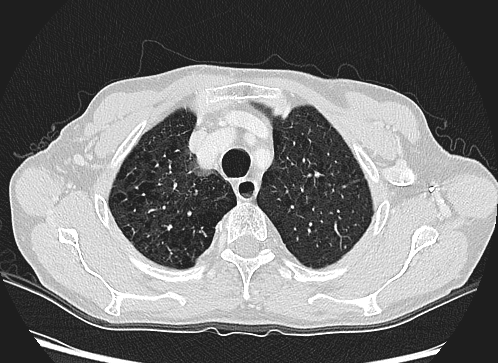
CT of the chest, series of four axial images, cranial to caudal, lung window.
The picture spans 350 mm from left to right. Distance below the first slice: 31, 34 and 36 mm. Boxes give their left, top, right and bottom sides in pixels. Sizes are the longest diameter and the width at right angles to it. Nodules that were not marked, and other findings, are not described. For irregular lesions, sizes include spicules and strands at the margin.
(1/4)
No nodule is recorded at this level.
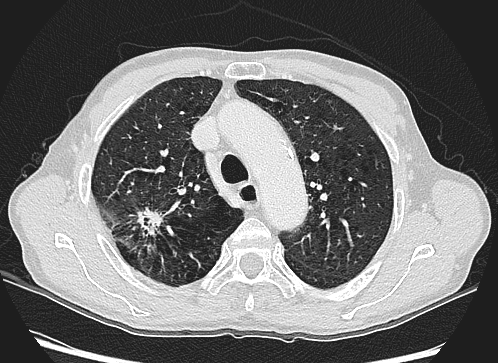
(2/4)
A solid nodule is seen in the right upper lobe; it measures about 20 x 17 mm on this slice. Its bounding box is left=137, top=207, right=161, bottom=234.
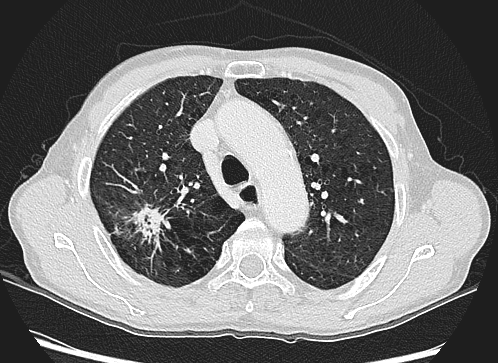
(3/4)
About 28 x 25 mm here. Its bounding box is left=133, top=204, right=169, bottom=242.
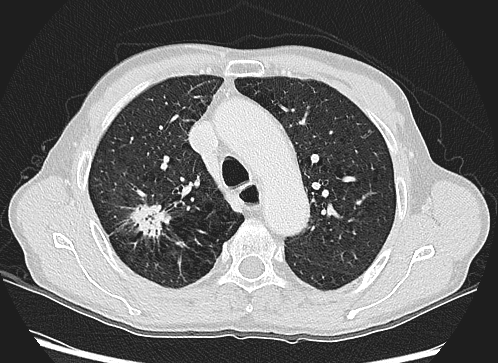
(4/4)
At this level it is about 28 x 23 mm. It lies within left=130, top=205, right=170, bottom=237.
IMPRESSION: Solid nodule in the right upper lobe, up to 28 mm on these images.